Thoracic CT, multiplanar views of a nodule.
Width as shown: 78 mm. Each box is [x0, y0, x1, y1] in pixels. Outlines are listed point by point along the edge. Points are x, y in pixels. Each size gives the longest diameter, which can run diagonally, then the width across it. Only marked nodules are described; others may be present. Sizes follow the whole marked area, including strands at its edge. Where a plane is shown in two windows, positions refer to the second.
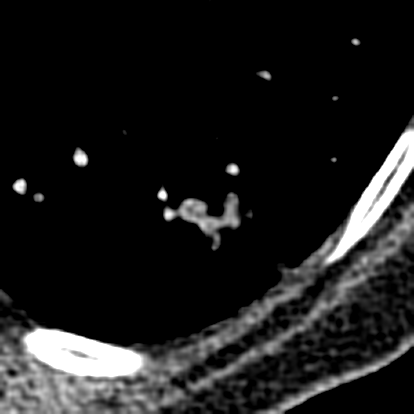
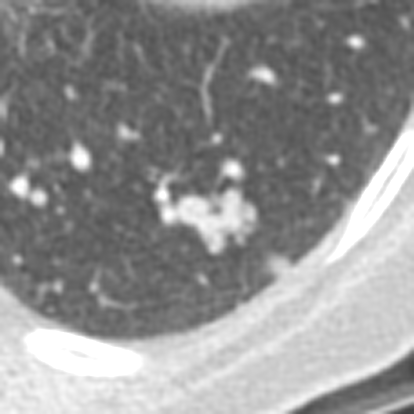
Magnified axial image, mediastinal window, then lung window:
Three nodules are seen on this slice. (1) 3 mm nodule, surrounded by aerated lung, within [33, 193, 48, 210]. (2) 17 by 13 mm solid nodule, peripheral, outline 257,229 253,205 237,189 222,196 184,196 167,209 169,217 198,232 207,248 219,256 247,244. (3) Nodule, 6 by 4 mm, outline 293,263 278,258 265,269 271,275 284,275.
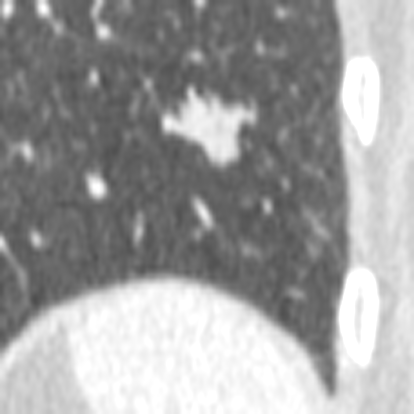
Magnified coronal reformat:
There is an irregular nodule or cluster of touching nodules in the lung, measuring about 17 by 14 mm. Its edge follows 181,101 178,115 165,124 166,131 182,132 221,169 239,156 244,125 256,117 253,108.
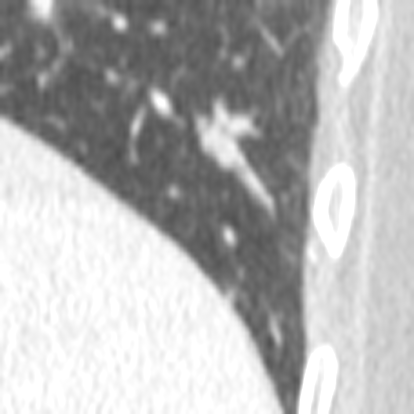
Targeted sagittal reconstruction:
There is a solid nodule in the lung, measuring about 13 by 11 mm. Its edge follows 213,106 198,118 208,156 221,169 235,169 246,156 242,140 255,131 256,119 236,117 225,106.
Summary: Multiple pulmonary nodules.